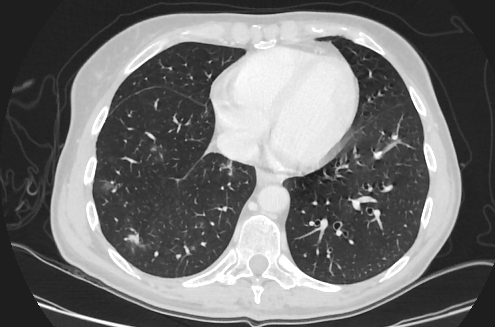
Chest CT, contrast-enhanced, transverse slice, lung window (level -450, width 1500 HU).
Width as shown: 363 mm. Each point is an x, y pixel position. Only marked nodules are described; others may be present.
Findings: There are two pulmonary nodules on this slice. (1) Solid nodule, 10 x 7 mm, in the right basal lung, posteriorly, close to the pleura, at (135, 239). (2) 4 mm nodule in the right basal zone, posterior, at (193, 248).
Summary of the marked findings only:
Multiple pulmonary nodules in the right lung, up to 10 mm here.